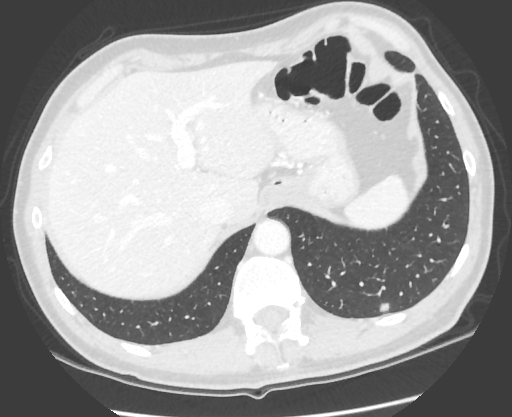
Thoracic CT, contrast-enhanced, axial image, lung window.
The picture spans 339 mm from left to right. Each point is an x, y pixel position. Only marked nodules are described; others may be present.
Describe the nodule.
There is a nodule in the lower zone of the left lung, posterior, measuring about 9 by 7 mm.
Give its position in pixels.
Location on the image: (385, 307).